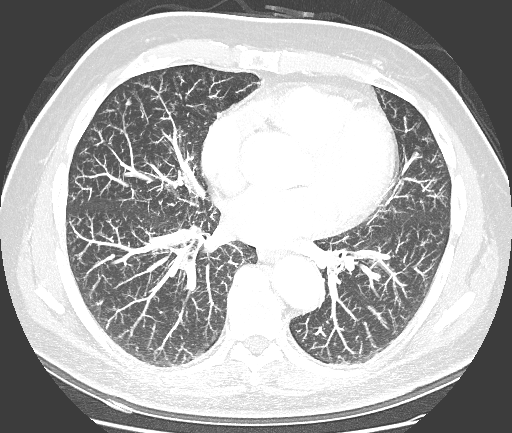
CT of the lungs, axial maximum intensity projection, 10 mm slab, lung window settings.
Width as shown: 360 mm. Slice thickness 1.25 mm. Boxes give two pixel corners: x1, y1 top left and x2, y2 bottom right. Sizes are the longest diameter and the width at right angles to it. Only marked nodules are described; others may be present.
{"findings": "This projection shows a pulmonary nodule of about 0.7 x 0.4 cm in the right lung, anterior.", "position": "Its bounding box is x1=125 y1=97 x2=131 y2=106.", "impression": "Right lung: pulmonary nodule, 0.7 cm."}